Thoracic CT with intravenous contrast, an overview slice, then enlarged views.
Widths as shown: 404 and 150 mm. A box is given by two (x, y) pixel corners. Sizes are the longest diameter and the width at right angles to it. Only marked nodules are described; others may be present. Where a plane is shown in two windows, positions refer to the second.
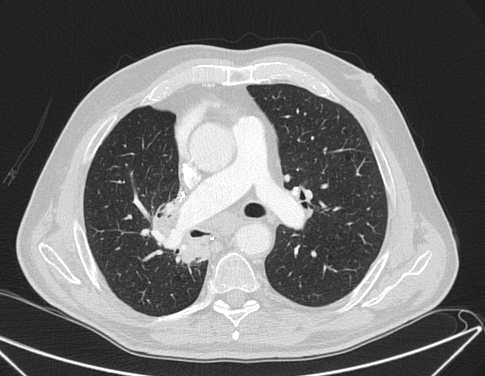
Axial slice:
Solid lung nodule in the right mid lung, abutting the mediastinal or hilar structures, about 2.6 x 2.1 cm. Location on the image: (181, 238)-(210, 262).
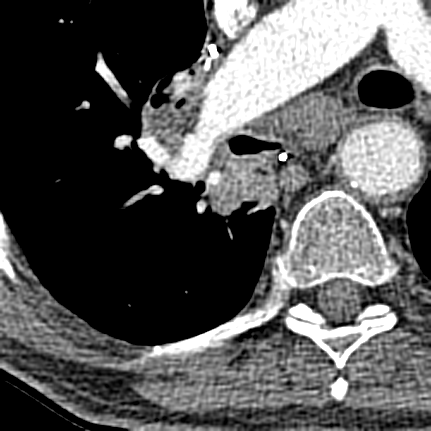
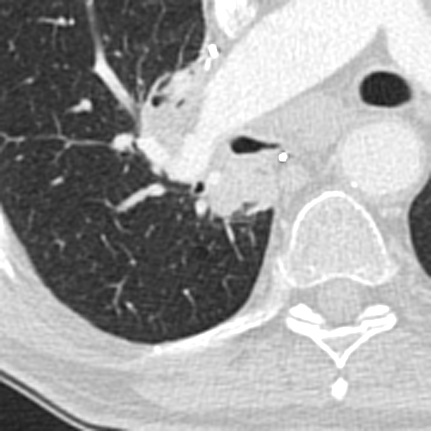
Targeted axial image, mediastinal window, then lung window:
About 2.6 x 2.1 cm here. On the soft-tissue window it remains visible, about 60 HU. Position: (208, 156)-(279, 214).
IMPRESSION: Solid lung nodule in the right mid zone, up to 2.6 cm on these images.